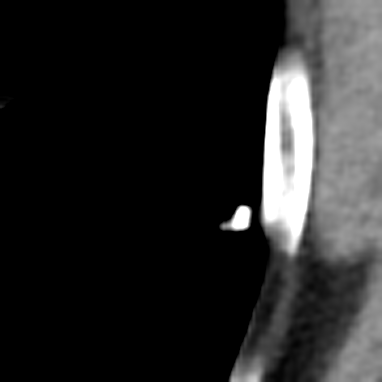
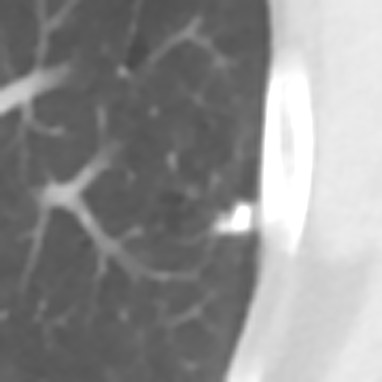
Thoracic CT, enlarged axial slice, shown in a soft-tissue window and a lung window.
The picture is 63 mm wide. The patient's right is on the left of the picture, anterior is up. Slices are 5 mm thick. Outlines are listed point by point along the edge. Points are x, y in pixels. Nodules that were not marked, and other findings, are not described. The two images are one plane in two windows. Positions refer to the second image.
FINDINGS: This slice shows a solid nodule of about 7 x 5 mm in the lung, abutting the pleura. Its edge follows (248, 200) (239, 200) (217, 222) (222, 236) (249, 231).
Conclusion: Solid nodule in the lung, 7 mm.